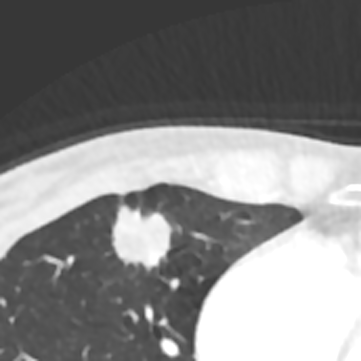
CT of the lungs, series of three enlarged axial images, cranial to caudal, lung window.
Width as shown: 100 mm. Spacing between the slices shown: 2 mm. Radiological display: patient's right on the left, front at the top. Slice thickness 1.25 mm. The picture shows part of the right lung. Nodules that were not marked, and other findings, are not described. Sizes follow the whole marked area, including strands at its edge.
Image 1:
A solid lung nodule is seen in the right lung, peripheral; it measures about 18 by 16 mm on this slice. It is of uniform soft-tissue density and hides the vessels within it.
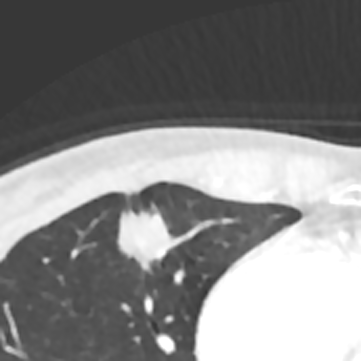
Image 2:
Cluster of touching nodules or irregular nodule in the right lung, subpleural, about 17 by 15 mm.
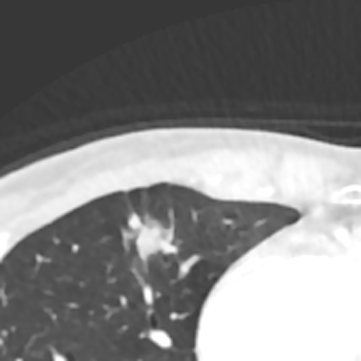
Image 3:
This slice shows a solid lung nodule of about 11 by 9 mm in the right lung.
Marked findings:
Solid lung nodule in the right lung, up to 18 mm on these images.